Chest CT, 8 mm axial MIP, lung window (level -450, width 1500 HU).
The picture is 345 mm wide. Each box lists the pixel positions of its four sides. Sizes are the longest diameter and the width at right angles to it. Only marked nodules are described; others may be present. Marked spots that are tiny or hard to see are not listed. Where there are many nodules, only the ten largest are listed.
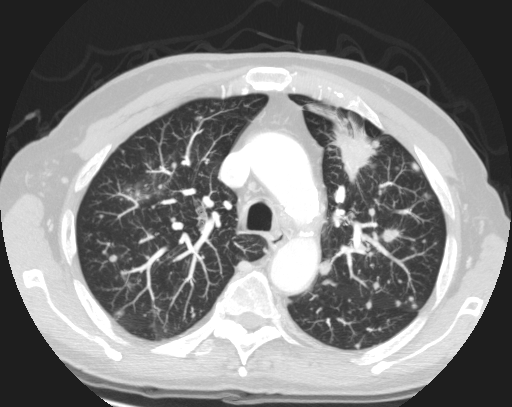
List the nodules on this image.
Numerous pulmonary lesions are seen on this projection. (1) 6 mm nodule in the right upper lung, within left=109, top=254, right=117, bottom=262. (2) Nodule, 6 mm, in the upper zone of the right lung, within left=135, top=190, right=141, bottom=197. (3) 12 x 9 mm solid nodule in the left upper lobe, within left=319, top=260, right=332, bottom=275. (4) 7 x 5 mm nodule in the left upper zone, posterior, within left=321, top=279, right=331, bottom=285. (5) Solid mass, 43 x 30 mm, in the left upper lobe, anterior, within left=334, top=123, right=380, bottom=184. (6) 7 x 5 mm nodule in the left upper lung, posterior, within left=366, top=300, right=372, bottom=309. (7) 6 mm nodule in the left upper lung, within left=369, top=208, right=375, bottom=217. (8) Nodule, 6 x 4 mm, in the left upper zone, posteriorly, within left=373, top=281, right=379, bottom=290. (9) 13 x 10 mm solid nodule in the left lung, within left=382, top=229, right=400, bottom=243. (10) Nodule, 9 x 6 mm, in the upper zone of the left lung, anteriorly, within left=412, top=160, right=420, bottom=172.